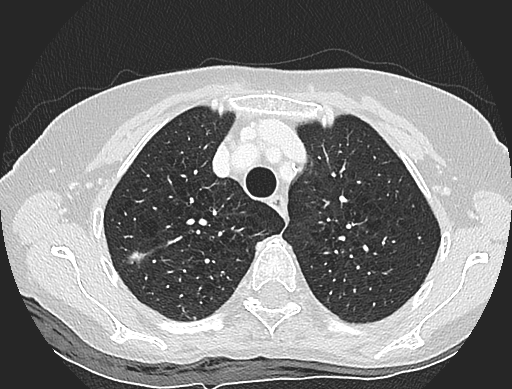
Thoracic CT with intravenous contrast, an overview slice, then enlarged views.
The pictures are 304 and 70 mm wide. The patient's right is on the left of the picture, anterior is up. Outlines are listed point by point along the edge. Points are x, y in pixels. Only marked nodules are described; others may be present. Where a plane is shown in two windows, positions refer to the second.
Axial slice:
This slice shows a pulmonary nodule of about 12 x 8 mm in the upper zone of the right lung, peripheral. Its outline runs through (146, 255) (144, 253) (134, 251) (132, 255) (129, 256) (129, 264) (133, 264) (135, 261) (140, 262).
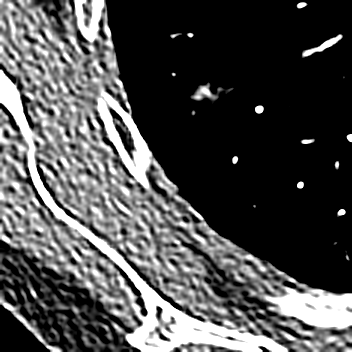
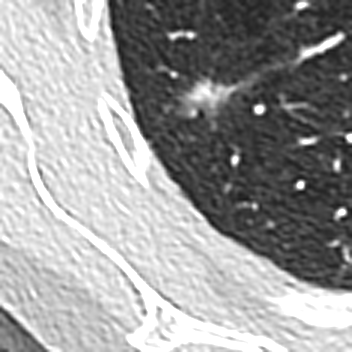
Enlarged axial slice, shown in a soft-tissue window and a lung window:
There is a pulmonary nodule in the upper zone of the right lung, subpleural, measuring about 12 x 8 mm. Distance to the pleura is about 8 mm. Outline: (236, 91) (229, 84) (199, 79) (184, 94) (184, 118) (218, 113).
Impression: Pulmonary nodule in the upper zone of the right lung, up to 12 mm on these images.